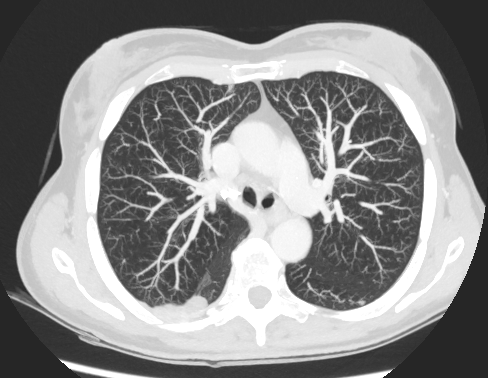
Chest CT, contrast-enhanced, axial MIP over 12 mm, lung window.
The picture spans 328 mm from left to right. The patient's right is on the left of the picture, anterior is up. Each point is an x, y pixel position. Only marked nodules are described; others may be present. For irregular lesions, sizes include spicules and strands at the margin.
FINDINGS: This projection shows two pulmonary lesions. (1) 5.1 x 1.9 cm mass in the right mid zone, posteriorly, at (171, 311). (2) 0.6 x 0.5 cm nodule in the left lung, posterior, at (362, 303).
Summary: Multiple pulmonary lesions in both lungs, up to 5.1 cm here.